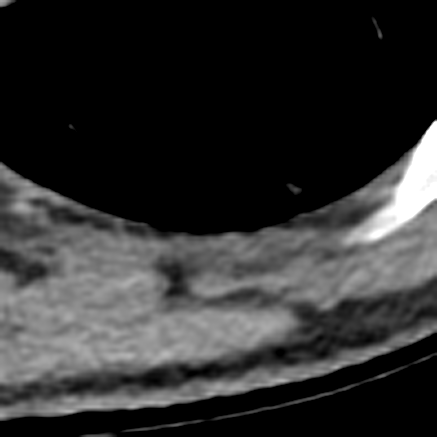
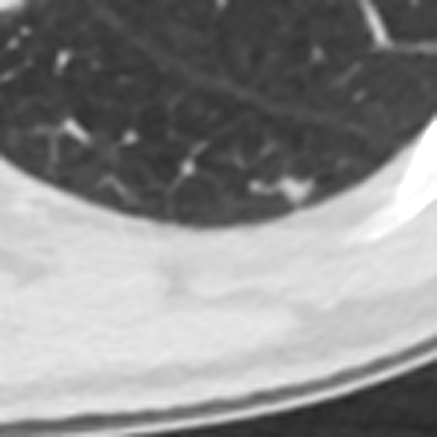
Chest CT, one nodule in several planes.
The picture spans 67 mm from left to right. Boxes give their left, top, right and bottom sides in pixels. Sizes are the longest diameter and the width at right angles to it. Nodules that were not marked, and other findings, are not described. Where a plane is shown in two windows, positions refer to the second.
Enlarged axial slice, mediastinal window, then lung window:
Nodule in the lung, about 5 mm. Location on the image: left=283, top=177, right=317, bottom=206.
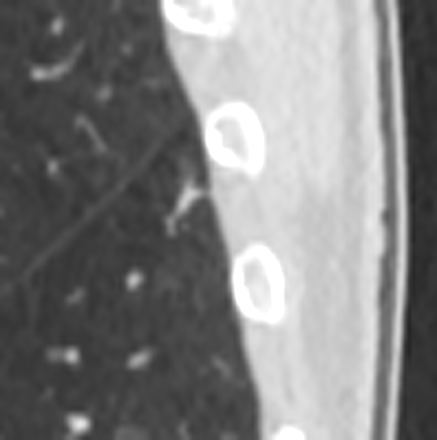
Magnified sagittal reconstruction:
Nodule in the lung, about 7 x 4 mm. Position: left=178, top=164, right=202, bottom=209.
IMPRESSION: Nodule in the lung. It has a volume of about 78 mm³ and a craniocaudal extent of 7 mm.